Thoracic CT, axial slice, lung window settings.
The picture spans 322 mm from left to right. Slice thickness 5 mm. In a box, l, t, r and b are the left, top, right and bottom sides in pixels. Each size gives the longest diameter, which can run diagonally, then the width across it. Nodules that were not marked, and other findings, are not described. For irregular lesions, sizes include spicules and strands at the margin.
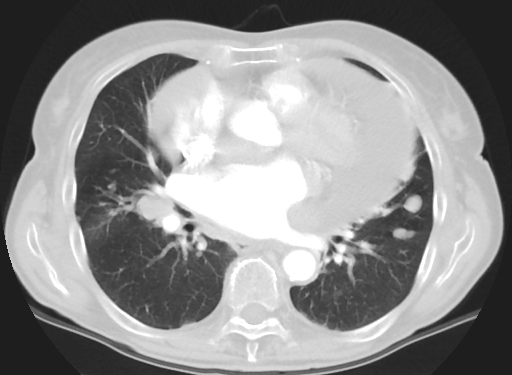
This slice shows at least four lesions. (1) Group of merging nodules or irregular mass, 3.2 x 2.1 cm, in the right mid zone, abutting the mediastinal or hilar structures, within l=125, t=194, r=175, b=228. (2) 0.5 x 0.4 cm nodule in the right mid zone, posterior, within l=195, t=252, r=202, b=257. (3) 1.4 x 0.8 cm nodule in the left lung, close to the pleura, within l=394, t=229, r=416, b=239. (4) 1.3 x 1.1 cm nodule in the left lung, peripheral, within l=403, t=195, r=421, b=212.